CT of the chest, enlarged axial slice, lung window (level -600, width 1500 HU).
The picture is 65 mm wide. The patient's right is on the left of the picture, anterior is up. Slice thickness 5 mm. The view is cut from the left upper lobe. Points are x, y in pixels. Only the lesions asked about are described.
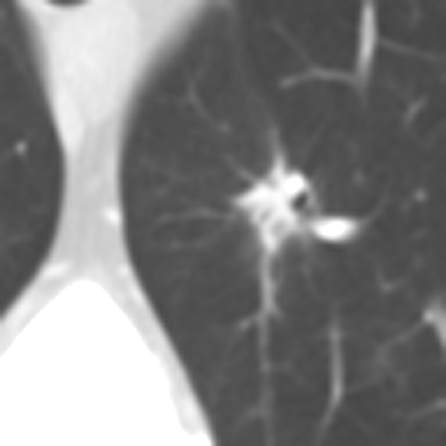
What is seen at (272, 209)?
Solid lung nodule in the left upper lobe, away from the chest wall, about 13 x 10 mm. It is of uniform soft-tissue density and hides the vessels within it.